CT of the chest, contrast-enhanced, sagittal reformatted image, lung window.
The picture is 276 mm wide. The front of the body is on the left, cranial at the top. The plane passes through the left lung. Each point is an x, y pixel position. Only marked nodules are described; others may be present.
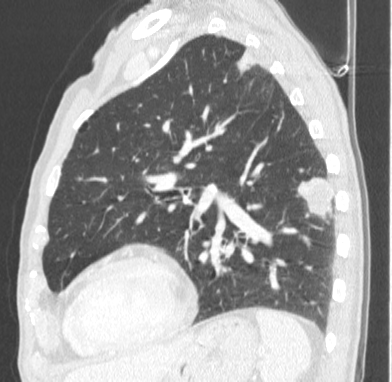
Description: There are two pulmonary lesions on this plane. (1) 16 x 13 mm solid nodule in the left lung, posterior, at (244, 63). (2) 31 x 24 mm solid mass in the left lung, posterior, at (318, 193).
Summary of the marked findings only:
Two pulmonary lesions, the largest 31 mm on this plane.